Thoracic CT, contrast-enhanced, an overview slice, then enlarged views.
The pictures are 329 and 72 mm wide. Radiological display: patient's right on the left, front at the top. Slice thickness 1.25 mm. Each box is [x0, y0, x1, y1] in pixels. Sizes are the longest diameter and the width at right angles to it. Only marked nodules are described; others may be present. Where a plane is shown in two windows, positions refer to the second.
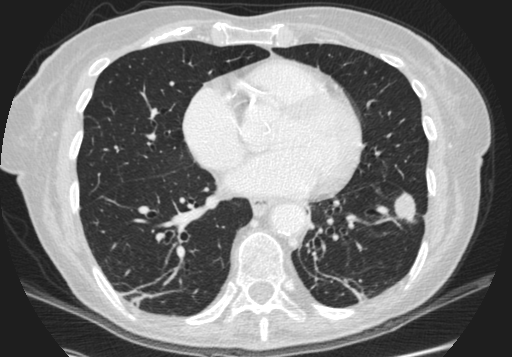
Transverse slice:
This slice shows a solid nodule of about 1.7 x 1.3 cm in the left lower lobe, subpleural. Location on the image: [396, 195, 415, 220].
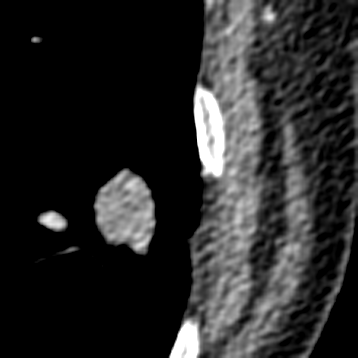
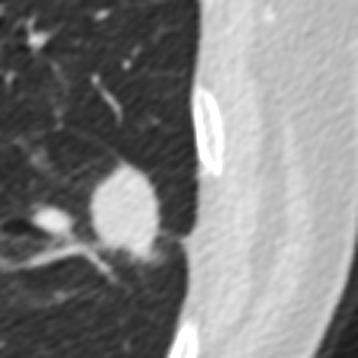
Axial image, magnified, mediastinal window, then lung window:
A solid nodule is seen in the left lower lobe, peripheral; it measures about 1.7 x 1.3 cm on this slice. It is dense throughout, with no ground-glass part. It is of soft-tissue attenuation, about 70 HU. Distance to the pleura is about 6 mm. Its bounding box is [96, 173, 159, 255].
Conclusion: Solid nodule in the left lower lobe, up to 1.7 cm on these images.